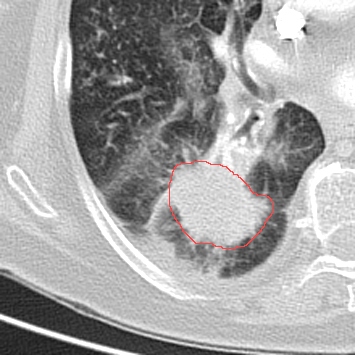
CT of the chest, magnified axial slice, lung window (level -450, width 1500 HU).
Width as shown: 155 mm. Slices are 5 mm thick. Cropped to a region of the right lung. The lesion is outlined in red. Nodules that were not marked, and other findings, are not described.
Solid mass in the right lung, about 46 by 34 mm. It is dense throughout, with no ground-glass part.